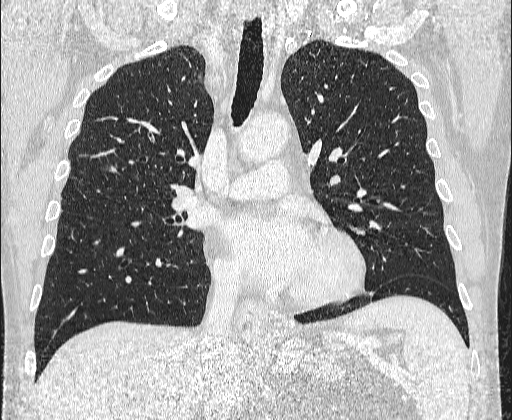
Chest CT with intravenous contrast, coronal reformat, lung window settings.
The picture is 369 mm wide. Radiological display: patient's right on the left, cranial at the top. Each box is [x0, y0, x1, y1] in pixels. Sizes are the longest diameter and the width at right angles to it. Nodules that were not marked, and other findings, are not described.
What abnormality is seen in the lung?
A part-solid nodule is seen in the right lung; it measures about 7 x 5 mm on this plane.
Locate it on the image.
Position: [108, 165, 117, 172].